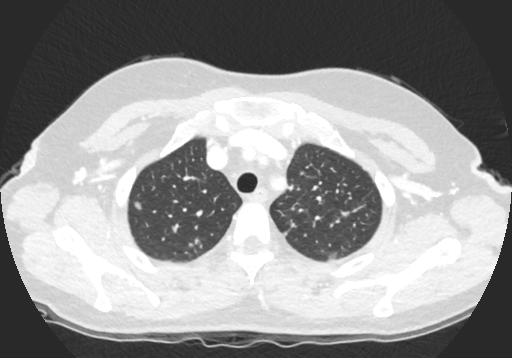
CT of the chest, contrast-enhanced, series of seven axial images, cranial to caudal, lung window settings.
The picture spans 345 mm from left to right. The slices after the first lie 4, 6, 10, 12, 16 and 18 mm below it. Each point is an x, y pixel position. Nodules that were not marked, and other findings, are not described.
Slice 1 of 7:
Three nodules are seen on this slice. (1) Lung nodule, 6 by 4 mm, in the right upper lung, close to the pleura, at (137, 204). (2) Lung nodule, 5 mm, in the upper zone of the right lung, posteriorly, at (197, 241). (3) 5 by 3 mm lung nodule in the left upper lung, at (345, 214).
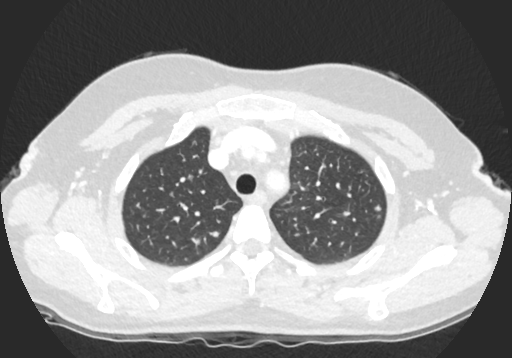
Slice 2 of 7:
Seven nodules are seen on this slice. (1) 6 by 4 mm lung nodule in the right upper lung, surrounded by aerated lung, at (190, 176). (2) Lung nodule, 4 mm, in the right upper zone, posterior, at (198, 241). (3) 4 mm lung nodule in the right upper zone, at (200, 170). (4) 5 mm lung nodule in the right upper zone, posterior, at (216, 234). (5) Lung nodule, 6 by 4 mm, in the left upper zone, surrounded by aerated lung, at (346, 214). (6) Lung nodule, 5 mm, in the left upper zone, subpleural, at (378, 209). (7) 4 mm lung nodule in the left upper zone, at (378, 216).
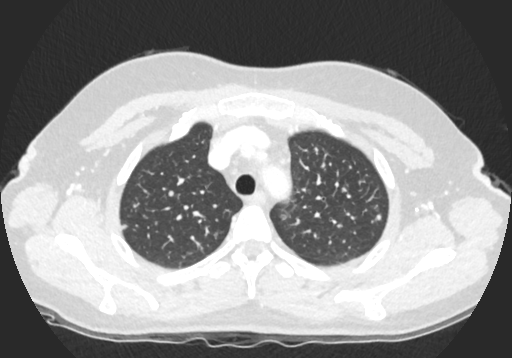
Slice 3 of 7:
There are eight pulmonary nodules on this slice. (1) 5 mm lung nodule in the right upper zone, abutting the pleura, at (124, 226). (2) 5 mm lung nodule in the upper zone of the right lung, away from the chest wall, at (171, 194). (3) 4 mm lung nodule in the right upper zone, posteriorly, at (216, 233). (4) Lung nodule, 5 mm, in the upper zone of the left lung, at (284, 216). (5) Lung nodule, 4 mm, in the left upper lung, anteriorly, at (316, 148). (6) Lung nodule, 4 mm, in the upper zone of the left lung, away from the chest wall, at (339, 226). (7) 4 mm lung nodule in the left upper lung, away from the chest wall, at (344, 190). (8) 5 mm lung nodule in the upper zone of the left lung, close to the pleura, at (379, 218).
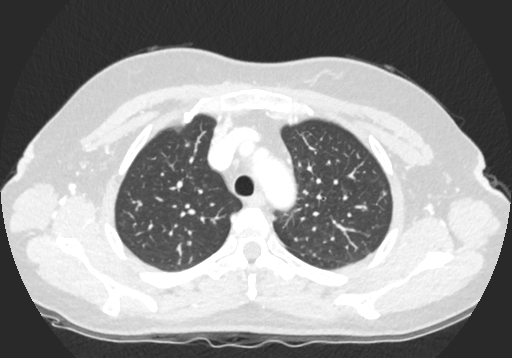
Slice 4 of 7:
This slice shows three pulmonary nodules. (1) 4 mm lung nodule in the right upper lung, posterior, at (189, 243). (2) 4 mm lung nodule in the upper zone of the left lung, posterior, at (296, 239). (3) Lung nodule, 4 mm, in the upper zone of the left lung, peripheral, at (384, 192).
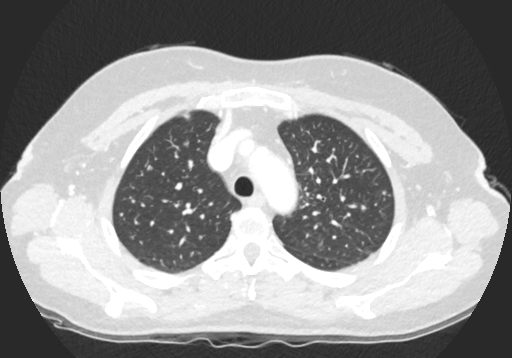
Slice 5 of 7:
Six nodules are seen on this slice. (1) Lung nodule, 4 mm, in the upper zone of the right lung, peripheral, at (122, 213). (2) Lung nodule, 4 mm, in the right upper lung, at (150, 167). (3) 4 mm lung nodule in the right upper lung, anterior, at (187, 144). (4) 4 mm lung nodule in the right upper zone, posterior, surrounded by aerated lung, at (200, 237). (5) Lung nodule, 5 mm, in the left upper lung, away from the chest wall, at (363, 208). (6) 4 mm lung nodule in the left upper zone, close to the pleura, at (384, 192).
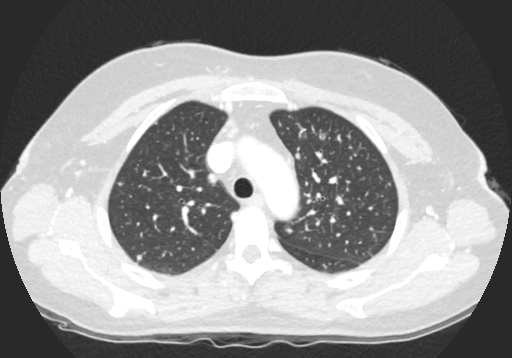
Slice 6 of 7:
Eight nodules are seen on this slice. (1) 5 mm lung nodule in the upper zone of the right lung, at (120, 184). (2) 5 mm lung nodule in the right upper lung, posteriorly, at (139, 257). (3) 9 by 6 mm lung nodule in the upper zone of the right lung, abutting the mediastinal or hilar structures, at (213, 180). (4) 9 by 5 mm lung nodule in the right upper lung, against the mediastinum or hilum, at (234, 214). (5) 6 by 4 mm lung nodule in the upper zone of the left lung, posteriorly, at (289, 230). (6) 7 by 4 mm lung nodule in the left upper zone, anterior, abutting the mediastinal or hilar structures, at (297, 155). (7) 3 mm lung nodule in the left upper zone, posterior, at (320, 245). (8) 6 mm lung nodule in the upper zone of the left lung, anterior, at (323, 136).
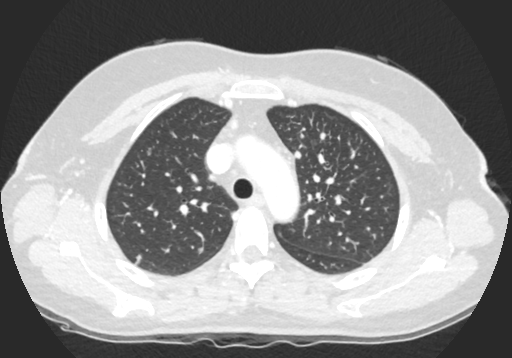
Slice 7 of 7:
There are four pulmonary nodules on this slice. (1) Lung nodule, 7 by 4 mm, in the right upper zone, posteriorly, at (139, 257). (2) 6 by 4 mm lung nodule in the right upper lung, posteriorly, at (201, 249). (3) Lung nodule, 6 by 4 mm, in the left upper lung, anteriorly, against the mediastinum or hilum, at (298, 155). (4) Lung nodule, 4 mm, in the upper zone of the left lung, anterior, at (302, 135).
IMPRESSION: Multiple pulmonary nodules in both lungs.